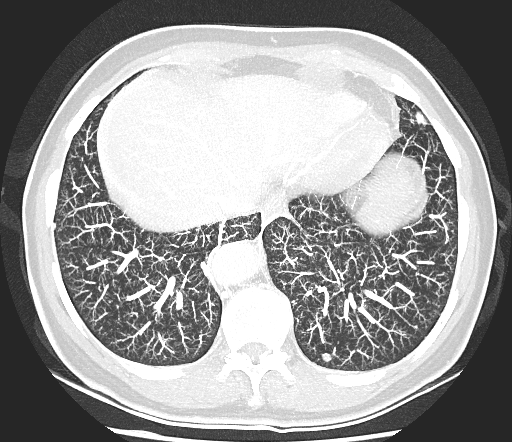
Chest CT, axial MIP over 12 mm, lung window settings.
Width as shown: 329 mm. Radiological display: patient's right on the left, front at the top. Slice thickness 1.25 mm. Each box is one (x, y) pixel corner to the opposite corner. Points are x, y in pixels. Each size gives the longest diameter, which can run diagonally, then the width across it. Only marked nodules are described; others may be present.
Description: There are two pulmonary nodules on this projection. (1) 0.9 x 0.7 cm solid lung nodule in the left lower zone, posteriorly, within (322, 353) to (335, 362). (2) 0.4 x 0.4 cm lung nodule in the left lower lung, posteriorly, at (416, 326).
Summary: Two pulmonary nodules in the left lung, the largest 0.9 cm on this projection.